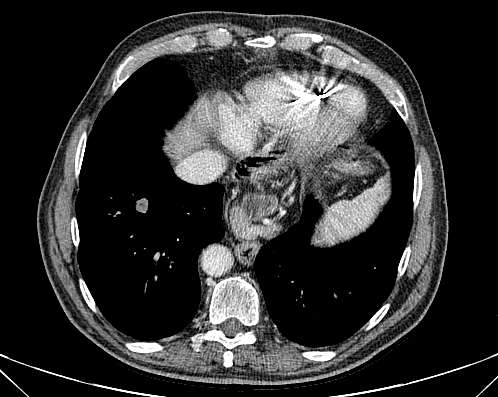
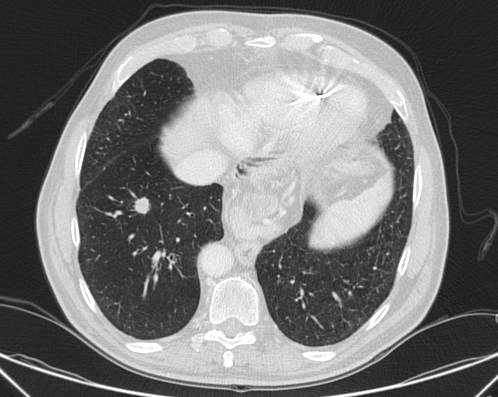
CT of the chest with intravenous contrast, axial slice through the lower lungs, mediastinal window, then lung window.
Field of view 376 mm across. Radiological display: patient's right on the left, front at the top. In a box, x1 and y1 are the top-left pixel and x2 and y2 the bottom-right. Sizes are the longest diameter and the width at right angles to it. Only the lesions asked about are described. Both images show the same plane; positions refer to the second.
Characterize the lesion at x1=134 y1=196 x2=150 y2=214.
Solid nodule in the right lower zone, surrounded by aerated lung, about 14 x 13 mm.